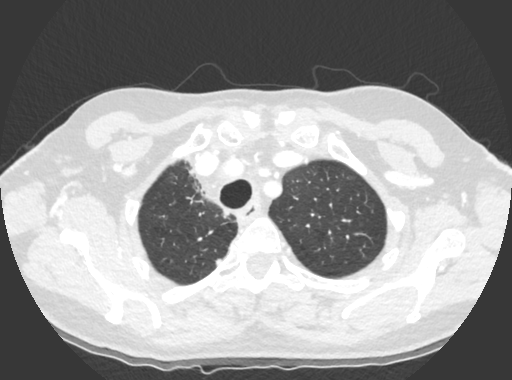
Chest CT, axial slice, lung window settings.
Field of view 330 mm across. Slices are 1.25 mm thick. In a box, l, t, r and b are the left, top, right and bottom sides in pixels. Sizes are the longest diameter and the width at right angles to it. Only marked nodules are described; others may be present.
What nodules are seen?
This slice shows two pulmonary nodules. (1) Nodule, 0.5 x 0.3 cm, in the right upper lung, posterior, abutting the mediastinal or hilar structures, within l=216, t=259, r=222, b=265. (2) Solid nodule, 0.6 x 0.4 cm, in the right upper lobe, within l=223, t=210, r=229, b=218.